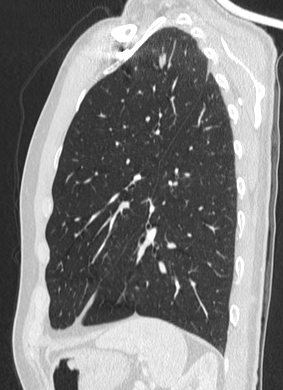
Chest CT, contrast-enhanced, sagittal reconstruction, lung window (level -500, width 1500 HU).
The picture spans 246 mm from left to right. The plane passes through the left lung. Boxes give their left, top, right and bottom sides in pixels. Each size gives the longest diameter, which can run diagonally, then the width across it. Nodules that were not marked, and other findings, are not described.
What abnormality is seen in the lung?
A solid nodule is seen in the left upper zone; it measures about 13 x 7 mm on this plane.
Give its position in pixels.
Position: left=159, top=55, right=166, bottom=68.